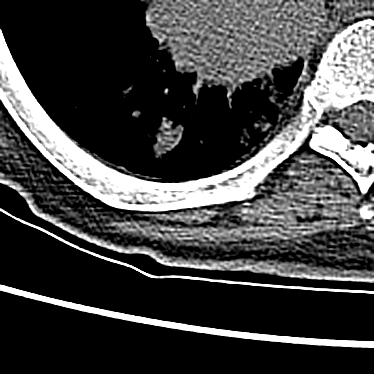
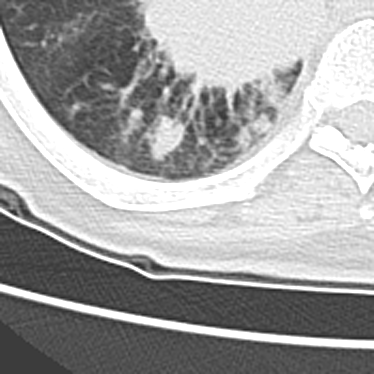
CT of the chest, enlarged transverse slice, shown in a soft-tissue window and a lung window.
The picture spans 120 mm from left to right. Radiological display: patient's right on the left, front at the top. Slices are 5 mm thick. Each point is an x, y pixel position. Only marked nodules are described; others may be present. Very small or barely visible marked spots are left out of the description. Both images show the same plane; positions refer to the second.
{"findings": "This slice shows at least five nodules. (1) Nodule, 9 x 5 mm, peripheral, at (136, 120). (2) 16 x 11 mm solid nodule, subpleural, at (163, 142). (3) Nodule, 3 mm, peripheral, at (203, 142). (4) Solid nodule, 7 x 4 mm, at (245, 136). (5) Lesion, 7 mm, at (265, 125).", "impression": "Multiple pulmonary nodules, up to 16 mm here."}